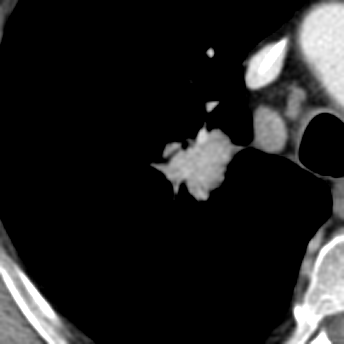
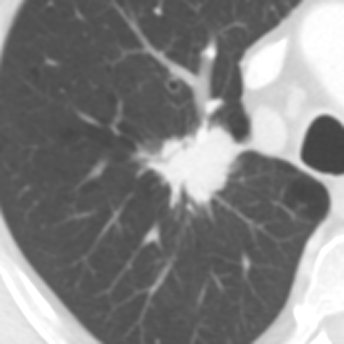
Chest CT, axial image, magnified, shown in a soft-tissue window and a lung window.
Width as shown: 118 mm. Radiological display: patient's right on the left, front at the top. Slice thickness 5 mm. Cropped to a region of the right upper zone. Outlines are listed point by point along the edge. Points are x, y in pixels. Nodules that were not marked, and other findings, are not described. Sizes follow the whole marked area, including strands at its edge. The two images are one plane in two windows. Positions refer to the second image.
Description: There is an irregular solid mass in the upper zone of the right lung, measuring about 32 x 26 mm. It is dense throughout, with no ground-glass part. On the soft-tissue window it remains visible, about 80 HU. Outline: 204,125 185,149 168,143 162,152 168,160 150,164 175,192 184,182 197,200 222,182 241,149.
Impression: Solid mass in the upper zone of the right lung, 32 mm.